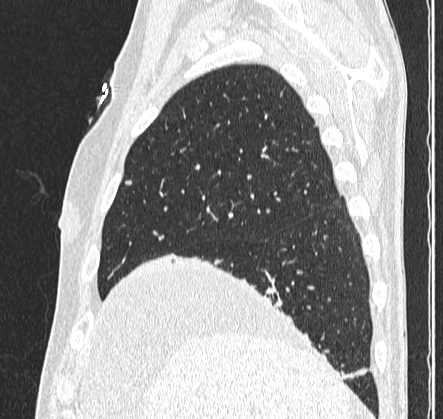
Thoracic CT with intravenous contrast, sagittal reconstruction, lung window settings.
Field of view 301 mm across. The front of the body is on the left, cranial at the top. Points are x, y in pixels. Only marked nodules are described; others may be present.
Findings: A nodule is seen in the mid zone, anteriorly; it measures about 6 mm on this plane. It lies at (129, 182).
IMPRESSION: Nodule in the mid zone, mean diameter 6 mm.